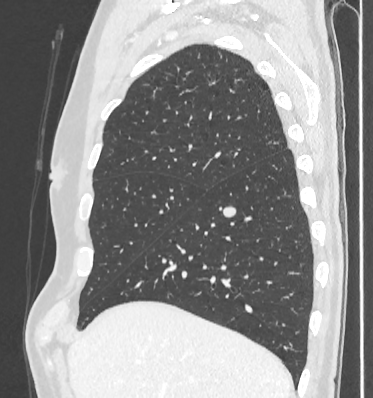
CT of the lungs with intravenous contrast, sagittal reformatted image, lung window settings.
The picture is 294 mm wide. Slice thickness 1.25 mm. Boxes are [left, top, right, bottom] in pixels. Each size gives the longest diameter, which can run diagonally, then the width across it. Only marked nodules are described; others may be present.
Findings: A solid nodule is seen in the mid zone; it measures about 11 by 10 mm on this plane. It is of uniform soft-tissue density and hides the vessels within it. Its bounding box is [225, 206, 236, 216].
Summary: Mid zone: solid nodule, 11 mm.